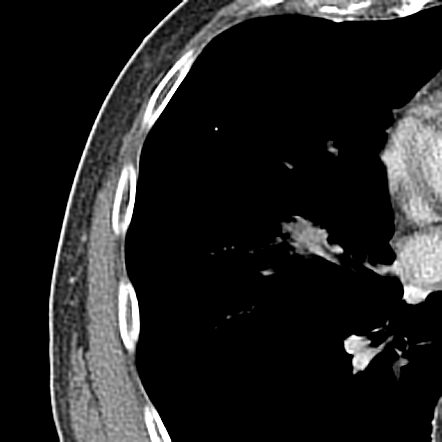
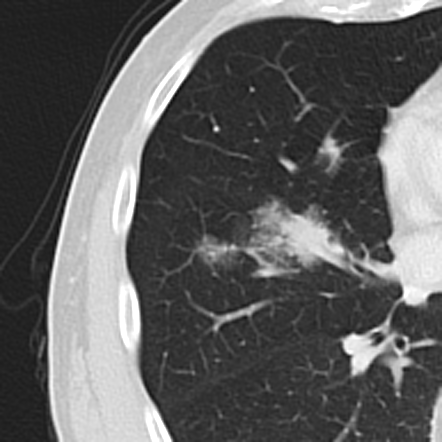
CT of the chest, enlarged axial image, shown in a soft-tissue window and a lung window.
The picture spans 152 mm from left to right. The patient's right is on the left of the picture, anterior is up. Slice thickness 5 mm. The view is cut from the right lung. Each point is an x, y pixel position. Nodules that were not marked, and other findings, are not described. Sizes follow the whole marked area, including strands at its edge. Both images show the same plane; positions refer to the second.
This slice shows at least three lesions. (1) 14 x 11 mm lung nodule in the right lung, at (214, 249). (2) Group of merging nodules or irregular mass, 35 x 22 mm, in the right lung, away from the chest wall, at (302, 235). (3) 11 x 8 mm lung nodule in the right lung, at (331, 148).